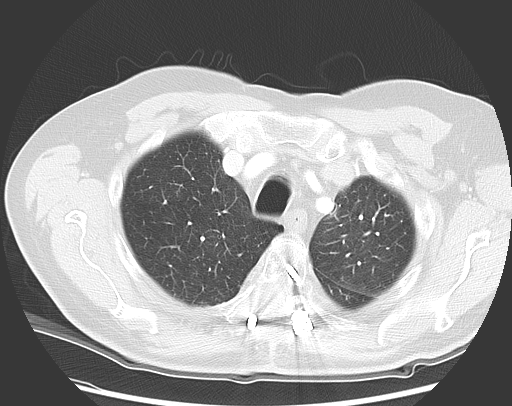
CT of the lungs with intravenous contrast, four axial slices from top to bottom, lung window (level -600, width 1500 HU).
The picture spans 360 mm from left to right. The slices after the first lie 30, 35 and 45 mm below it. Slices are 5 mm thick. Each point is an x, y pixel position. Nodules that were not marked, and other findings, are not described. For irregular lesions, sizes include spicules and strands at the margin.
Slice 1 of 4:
No marked nodule on this slice.
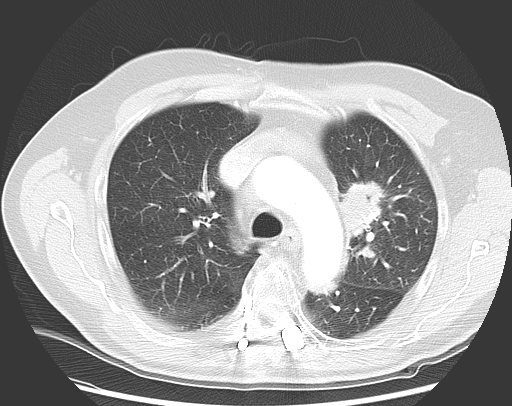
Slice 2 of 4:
This slice shows a solid mass of about 46 by 31 mm in the left upper lobe, abutting the mediastinal or hilar structures. It is of uniform soft-tissue density and hides the vessels within it. Location on the image: (359, 207).
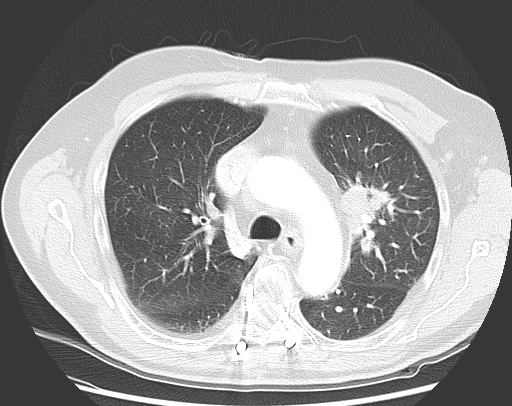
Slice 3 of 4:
The mass measures about 38 by 27 mm here. Position: (358, 204).
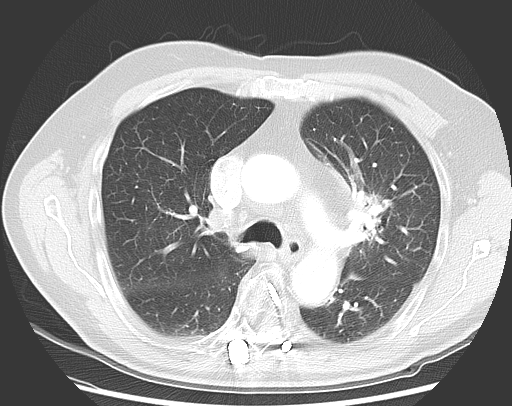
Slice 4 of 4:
The mass measures about 18 by 16 mm here. It lies at (369, 200).
Summary: Solid mass in the left upper lobe, up to 46 mm on these images.